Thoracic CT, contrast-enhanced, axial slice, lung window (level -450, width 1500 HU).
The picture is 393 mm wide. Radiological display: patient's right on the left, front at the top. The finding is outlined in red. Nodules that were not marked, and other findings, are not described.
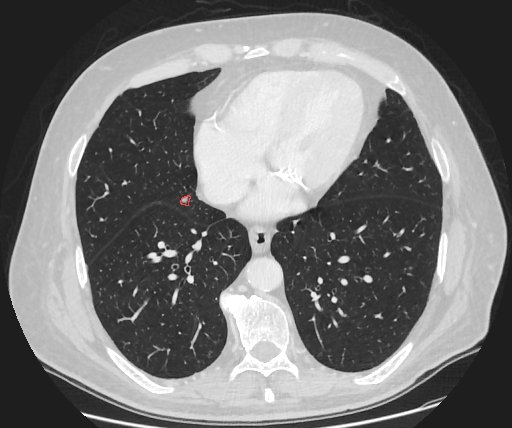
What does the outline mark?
There is a nodule in the right lower zone, measuring about 7 mm.